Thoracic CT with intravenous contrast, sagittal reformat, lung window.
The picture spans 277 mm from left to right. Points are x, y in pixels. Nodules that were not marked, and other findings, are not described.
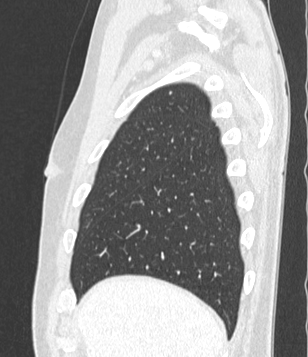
On this image: This plane shows a nodule of about 4 mm in the upper lobe. Location on the image: (170, 92).
Impression: 4 mm nodule in the upper lobe.